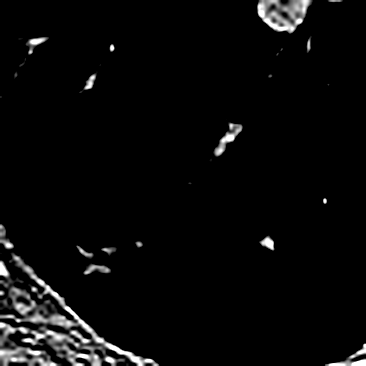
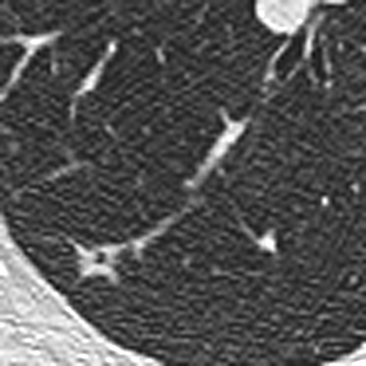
Chest CT, one nodule in several planes.
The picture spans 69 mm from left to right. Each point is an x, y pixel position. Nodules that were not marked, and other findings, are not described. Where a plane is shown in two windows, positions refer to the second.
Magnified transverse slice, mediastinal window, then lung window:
There is a nodule in the lung, subpleural, measuring about 9 by 6 mm. It lies at (102, 262).
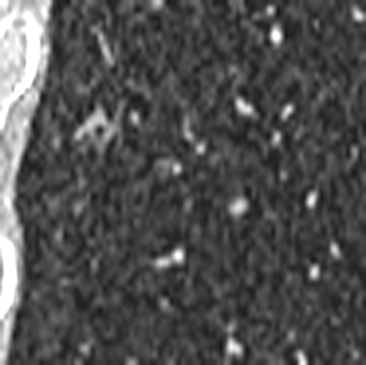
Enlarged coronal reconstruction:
Nodule in the lung, about 6 mm. Location on the image: (99, 127).
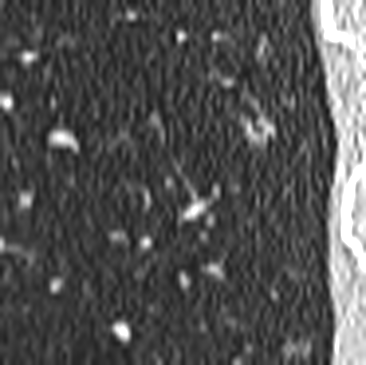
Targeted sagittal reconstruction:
This plane shows a nodule of about 7 mm in the lung. Location on the image: (265, 127).
Conclusion: Nodule in the lung. It is 9 by 6 mm at its widest and spans 5 mm craniocaudally.